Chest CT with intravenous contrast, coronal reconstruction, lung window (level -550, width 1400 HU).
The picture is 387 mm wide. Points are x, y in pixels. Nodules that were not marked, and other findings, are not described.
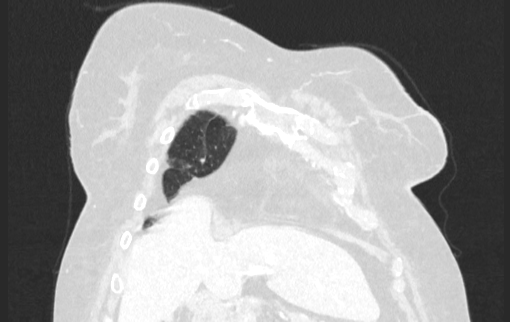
- Findings: This plane shows a nodule of about 5 mm in the right lung.
- Position: It lies at (203, 160).
- Impression: Nodule in the right lung, 5 mm.